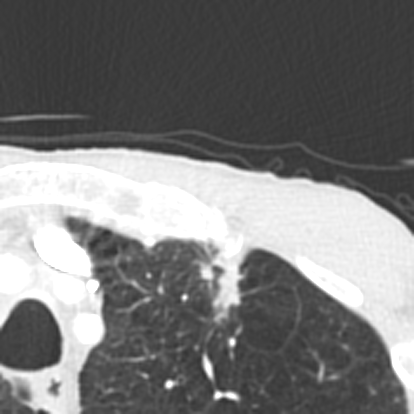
CT of the chest, magnified transverse slice, lung window.
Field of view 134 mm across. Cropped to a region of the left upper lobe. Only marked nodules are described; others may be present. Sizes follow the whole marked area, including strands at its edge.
FINDINGS: Solid pulmonary nodule in the left upper lobe, against the costal pleura, about 24 x 16 mm.